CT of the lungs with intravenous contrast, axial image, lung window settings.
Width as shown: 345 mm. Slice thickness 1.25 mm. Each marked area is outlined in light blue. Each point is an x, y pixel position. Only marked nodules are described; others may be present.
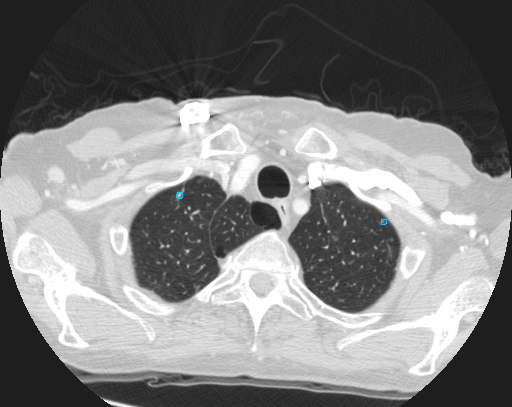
- Findings: This slice shows two pulmonary nodules. (1) 0.4 x 0.3 cm nodule in the right upper zone, anterior, at (179, 195). (2) 0.3 x 0.3 cm nodule in the left upper lung, at (383, 221).
- Impression: Two pulmonary nodules, one in each lung, the largest 0.4 cm on this slice.